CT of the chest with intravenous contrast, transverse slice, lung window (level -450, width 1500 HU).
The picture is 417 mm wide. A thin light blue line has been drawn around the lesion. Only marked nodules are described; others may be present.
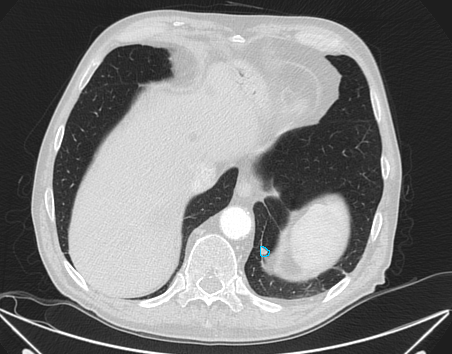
There is a nodule in the left basal lung, posteriorly, measuring about 8 mm.